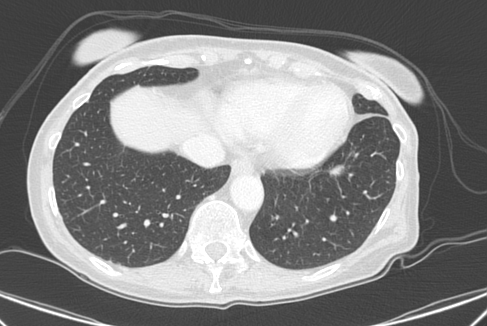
Chest CT with intravenous contrast, transverse slice, lung window.
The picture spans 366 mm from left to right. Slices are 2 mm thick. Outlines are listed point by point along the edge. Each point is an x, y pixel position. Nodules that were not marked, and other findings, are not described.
Solid nodule in the left lower zone, about 14 x 8 mm. Its edge follows 345,165 343,164 338,165 331,170 329,174 341,175.